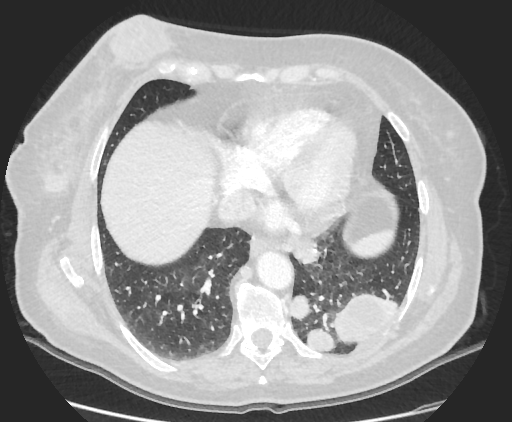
CT of the chest with intravenous contrast, axial image, lung window (level -500, width 1500 HU).
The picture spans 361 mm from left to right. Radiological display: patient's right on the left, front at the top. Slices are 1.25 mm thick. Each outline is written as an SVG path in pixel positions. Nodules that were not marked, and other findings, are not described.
FINDINGS: There are four pulmonary lesions on this slice. (1) 18 x 14 mm solid nodule in the left basal zone, posteriorly, outline M304 295H299L295 297L292 301L290 311L295 319H302L309 312L308 302Z. (2) Solid nodule, 19 x 16 mm, in the left basal lung, outline M309 239L303 242L294 251V257L302 262L311 263L316 260L318 256V248L316 242L312 239Z. (3) 21 x 16 mm solid nodule in the left basal zone, posteriorly, outline M307 335L306 337L307 343L312 348L318 351L329 350L334 346L331 336L326 331L314 329Z. (4) Solid mass, 48 x 28 mm, in the left basal zone, posterior, outline M396 303L391 299L381 298L372 295L361 296L348 303L335 318L334 323L335 332L343 341L342 343L356 341L370 333L385 321L397 307Z.
IMPRESSION: Multiple pulmonary lesions in the left lung, up to 48 mm here.